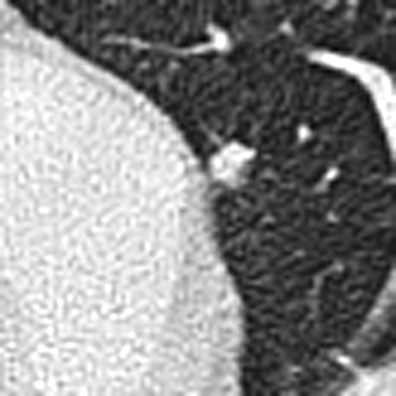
CT of the lungs, magnified transverse slice, lung window settings.
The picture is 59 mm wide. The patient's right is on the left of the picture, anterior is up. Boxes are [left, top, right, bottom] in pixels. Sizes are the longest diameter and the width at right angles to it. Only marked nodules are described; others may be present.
Solid nodule in the lung, against the mediastinum or hilum, about 7 mm. It is of uniform soft-tissue density and hides the vessels within it. It lies within [212, 142, 255, 187].